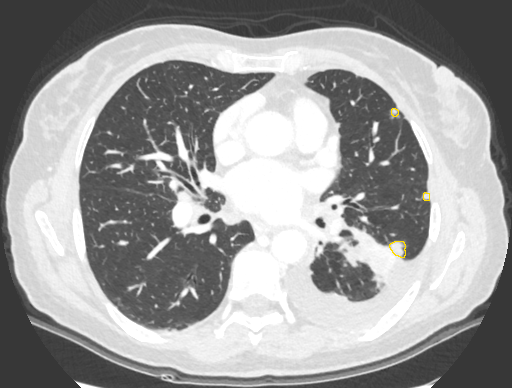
Thoracic CT, axial image, lung window settings.
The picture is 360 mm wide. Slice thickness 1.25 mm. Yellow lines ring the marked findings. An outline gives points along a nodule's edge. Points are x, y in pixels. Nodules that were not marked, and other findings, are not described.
FINDINGS: There are three pulmonary nodules on this slice. (1) 0.5 x 0.4 cm solid nodule in the left lung, anteriorly, at (394, 112). (2) Nodule, 1.2 x 1.0 cm, in the left lung, posterior, outline (390, 245) (396, 254) (403, 256) (404, 245) (402, 242) (395, 242). (3) 0.5 x 0.4 cm solid nodule in the left lung, at (426, 196).
IMPRESSION: Three pulmonary nodules in the left lung, the largest 1.2 cm on this slice.